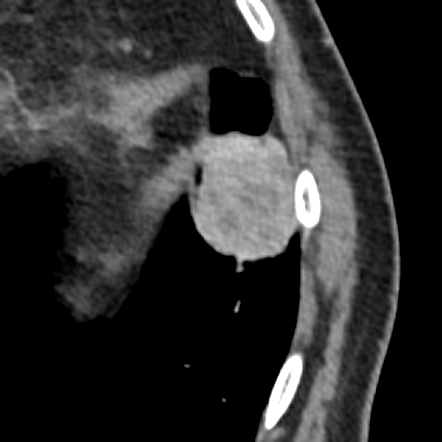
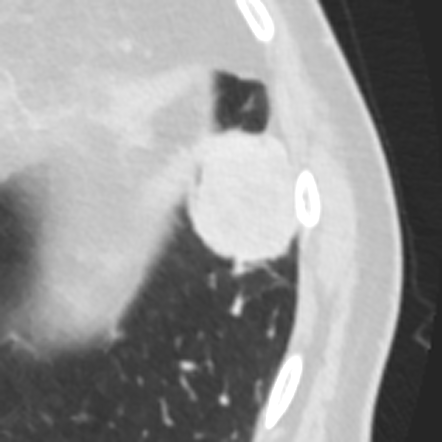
Thoracic CT, one mass in several planes.
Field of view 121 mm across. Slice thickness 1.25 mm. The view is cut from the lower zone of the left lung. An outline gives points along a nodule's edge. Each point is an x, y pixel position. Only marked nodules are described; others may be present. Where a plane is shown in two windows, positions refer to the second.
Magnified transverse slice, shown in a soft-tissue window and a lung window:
A round solid mass is seen in the left lower lung; it measures about 36 x 32 mm on this slice. It is of uniform soft-tissue density and hides the vessels within it. On the soft-tissue window it remains visible, about 80 HU. Outline: (233, 132) (218, 138) (208, 149) (206, 175) (197, 198) (197, 220) (201, 236) (211, 246) (232, 258) (253, 264) (282, 255) (292, 237) (295, 177) (286, 147) (277, 138) (255, 138).
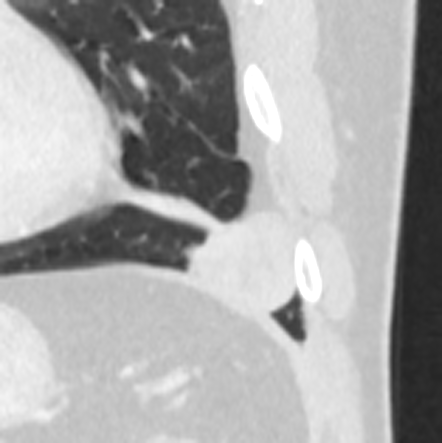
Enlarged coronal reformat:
This plane shows a solid mass of about 32 x 25 mm in the lower zone of the left lung. Outline: (207, 242) (196, 255) (189, 277) (190, 284) (217, 292) (233, 303) (257, 303) (263, 310) (271, 310) (285, 300) (296, 284) (294, 240) (286, 220) (247, 220) (239, 237).
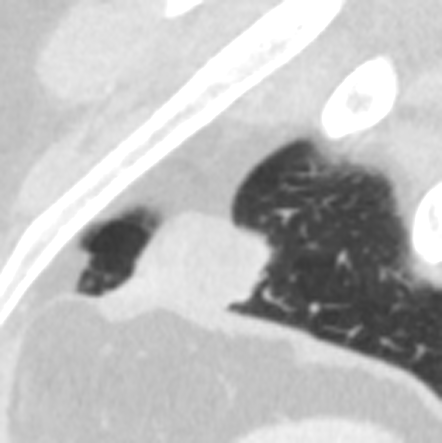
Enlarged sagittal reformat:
There is a solid mass in the left lower lung, measuring about 46 x 27 mm. Its outline runs through (262, 238) (243, 234) (228, 220) (176, 220) (166, 234) (154, 240) (139, 276) (107, 301) (186, 303) (201, 310) (220, 310) (238, 299) (242, 288) (258, 280) (267, 259).
Summary: Solid mass in the left lower zone, up to 46 mm on these images.